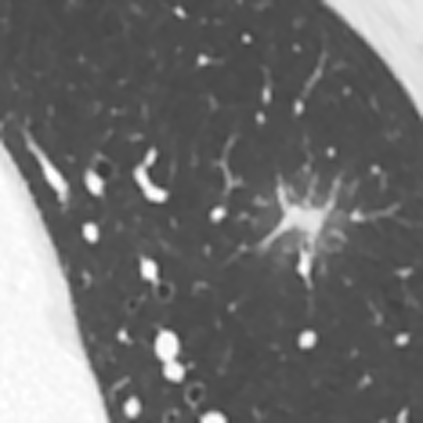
CT of the chest, axial image, magnified, lung window settings.
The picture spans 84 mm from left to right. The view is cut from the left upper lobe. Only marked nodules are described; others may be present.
This slice shows an irregular nodule or cluster of touching nodules of about 12 x 10 mm in the left upper lobe.